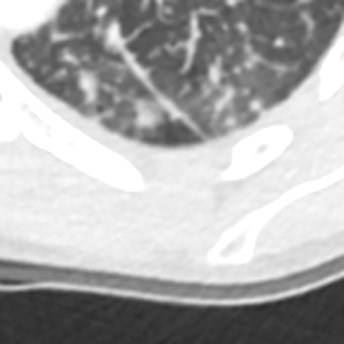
Thoracic CT, seven magnified axial slices from top to bottom, lung window.
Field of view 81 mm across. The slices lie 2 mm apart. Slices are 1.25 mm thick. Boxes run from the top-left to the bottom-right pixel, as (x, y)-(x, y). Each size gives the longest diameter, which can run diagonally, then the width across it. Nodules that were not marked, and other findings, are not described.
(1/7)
Three nodules are seen on this slice. (1) Lesion, 8 x 5 mm, within (79, 71)-(97, 102). (2) Lesion, 8 mm, within (135, 101)-(160, 126). (3) Nodule, 4 mm, in contact with the chest wall pleura, within (251, 101)-(264, 113).
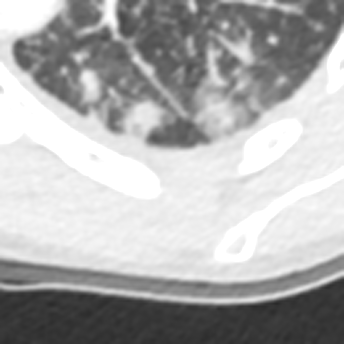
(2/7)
Four nodules are seen on this slice. (1) Nodule, 3 mm, away from the chest wall, within (77, 50)-(88, 62). (2) Lesion, 9 x 6 mm, within (79, 69)-(100, 105). (3) Lesion, 12 x 9 mm, within (119, 101)-(166, 139). (4) Lesion, 13 x 10 mm, within (194, 95)-(245, 137).
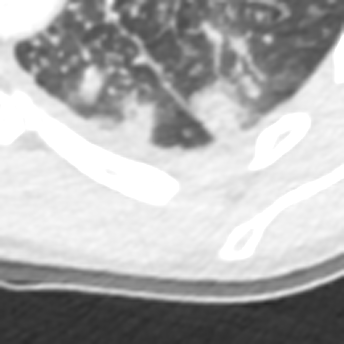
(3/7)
There are three pulmonary nodules on this slice. (1) 10 x 6 mm lesion, within (75, 64)-(105, 107). (2) 12 x 9 mm lesion, within (120, 95)-(155, 142). (3) 15 x 14 mm lesion, within (188, 85)-(248, 142).
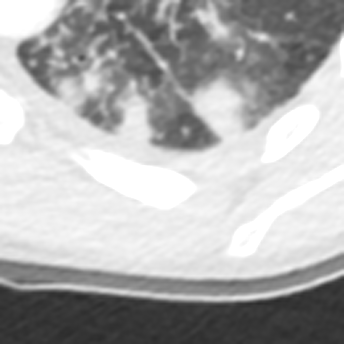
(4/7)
This slice shows three pulmonary nodules. (1) 11 x 8 mm lesion, within (58, 69)-(102, 110). (2) 12 x 10 mm lesion, within (115, 90)-(155, 139). (3) Lesion, 15 x 12 mm, within (191, 77)-(248, 139).
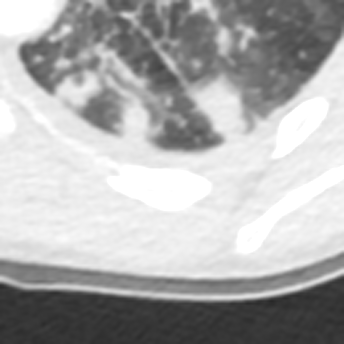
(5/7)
This slice shows three pulmonary nodules. (1) 12 x 9 mm lesion, within (56, 74)-(104, 112). (2) Lesion, 11 x 9 mm, within (115, 98)-(147, 142). (3) Lesion, 16 x 11 mm, within (196, 74)-(245, 139).
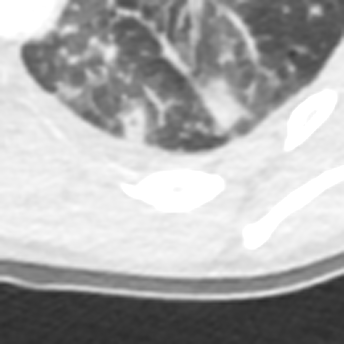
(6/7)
This slice shows two pulmonary nodules. (1) Lesion, 8 x 6 mm, within (125, 111)-(151, 142). (2) Lesion, 13 x 12 mm, within (199, 77)-(249, 131).
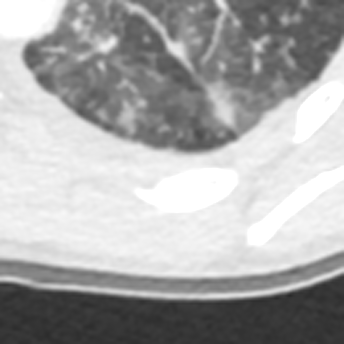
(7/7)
There are two pulmonary nodules on this slice. (1) 5 mm lesion, within (120, 107)-(134, 126). (2) 11 x 5 mm lesion, within (209, 85)-(235, 127).
Impression: These slices show multiple nodules.